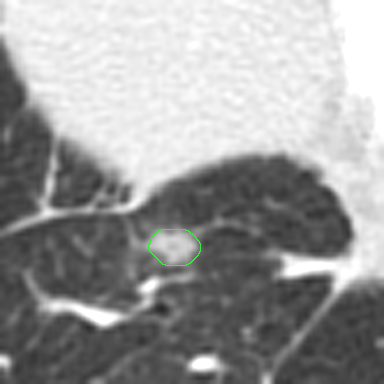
Chest CT, targeted axial image, lung window.
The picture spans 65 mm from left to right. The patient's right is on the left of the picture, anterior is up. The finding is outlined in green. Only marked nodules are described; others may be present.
A nodule is seen in the lung, away from the chest wall; it measures about 0.8 x 0.6 cm on this slice.